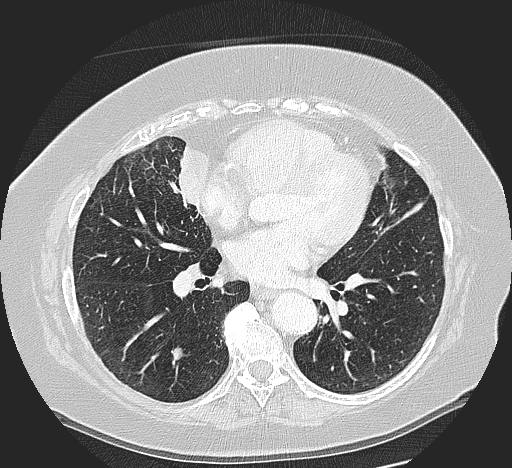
Thoracic CT, contrast-enhanced, axial image, lung window (level -500, width 1500 HU).
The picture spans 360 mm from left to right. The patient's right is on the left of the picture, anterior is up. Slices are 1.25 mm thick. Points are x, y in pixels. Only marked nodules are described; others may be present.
{"findings": "This slice shows two pulmonary lesions. (1) Solid pulmonary nodule, 8 mm, in the right lung, posterior, at (177, 354). (2) 42 x 22 mm solid mass in the mid zone of the right lung, anterior, at (194, 166).", "impression": "Two pulmonary lesions in the right lung, the largest 42 mm on this slice."}